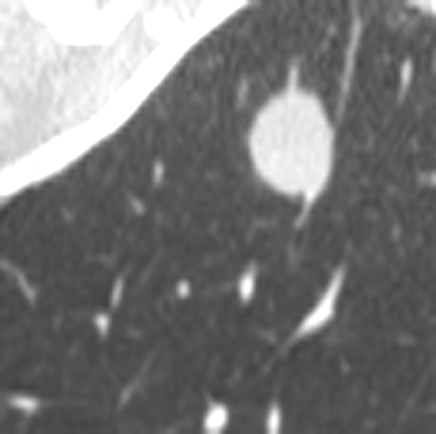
CT of the chest, targeted sagittal reformat, lung window (level -600, width 1500 HU).
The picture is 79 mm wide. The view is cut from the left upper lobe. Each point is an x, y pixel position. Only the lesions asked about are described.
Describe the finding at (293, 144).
Solid nodule in the left upper lobe, about 1.9 x 1.6 cm. It is of uniform soft-tissue density and hides the vessels within it.